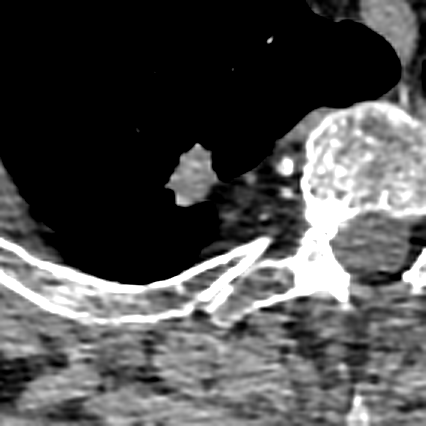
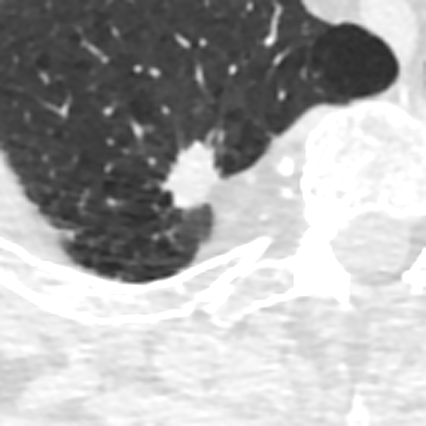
Thoracic CT, several views of one nodule.
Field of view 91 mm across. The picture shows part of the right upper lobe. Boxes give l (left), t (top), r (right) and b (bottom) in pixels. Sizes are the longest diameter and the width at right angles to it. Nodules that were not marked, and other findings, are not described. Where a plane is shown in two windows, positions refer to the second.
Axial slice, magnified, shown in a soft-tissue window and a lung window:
Solid nodule in the right upper lobe, about 15 by 11 mm. It is dense throughout, with no ground-glass part. It is of soft-tissue attenuation, about 50 HU. It lies within l=165, t=143, r=222, b=208.
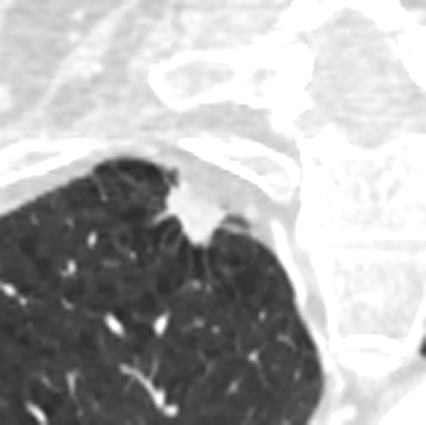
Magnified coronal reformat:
This plane shows a solid nodule of about 14 by 11 mm in the right upper lobe. It lies within l=168, t=187, r=226, b=242.
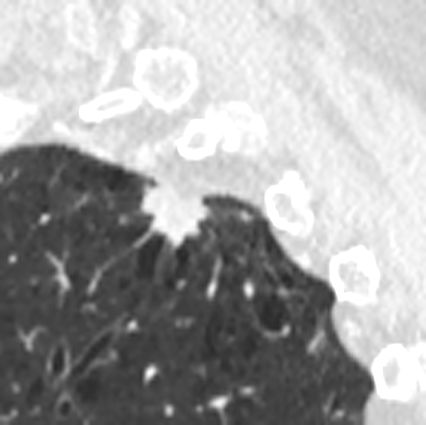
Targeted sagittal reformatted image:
There is a solid nodule in the right upper lobe, measuring about 14 by 13 mm. Position: l=146, t=187, r=207, b=242.
IMPRESSION: Solid nodule in the right upper lobe. It is 15 by 11 mm at its widest and spans 12 mm craniocaudally.